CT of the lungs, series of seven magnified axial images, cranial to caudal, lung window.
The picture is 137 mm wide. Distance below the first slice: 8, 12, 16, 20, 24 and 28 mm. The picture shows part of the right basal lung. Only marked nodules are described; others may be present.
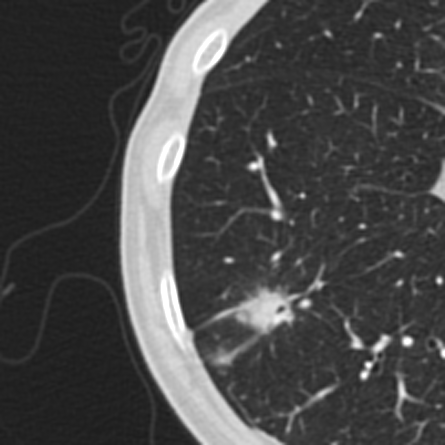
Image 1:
This slice shows a solid pulmonary nodule of about 1.6 x 1.2 cm in the basal zone of the right lung.
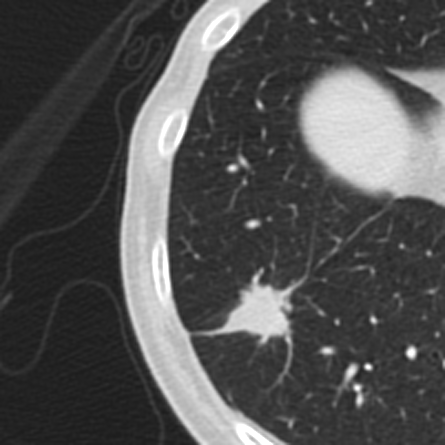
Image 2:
The pulmonary nodule measures about 2.5 x 1.9 cm here. It is dense throughout, with no ground-glass part.
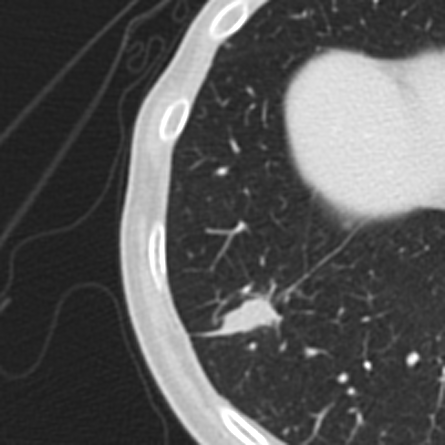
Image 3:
At this level it is about 1.9 x 1.0 cm.
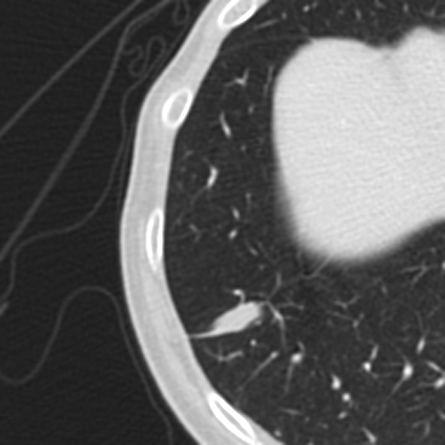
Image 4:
It measures about 1.6 x 0.7 cm on this slice.
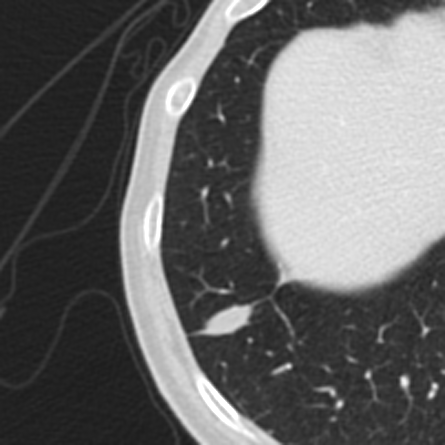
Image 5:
At this level it is about 1.7 x 0.7 cm.
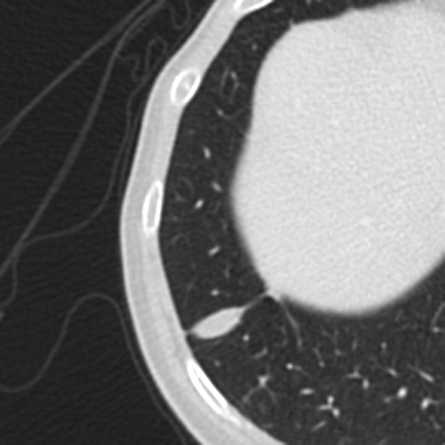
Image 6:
It measures about 1.7 x 0.7 cm on this slice.
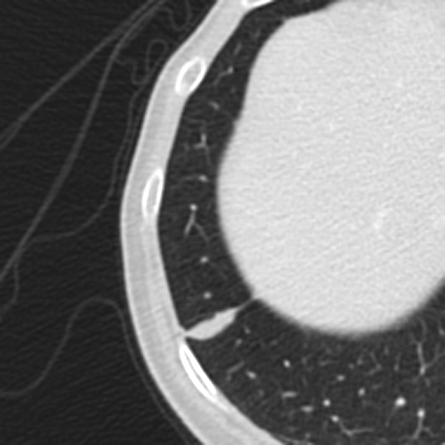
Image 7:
At this level it is about 1.8 x 0.6 cm.
Conclusion: Solid pulmonary nodule in the right basal lung, up to 2.5 cm on these images.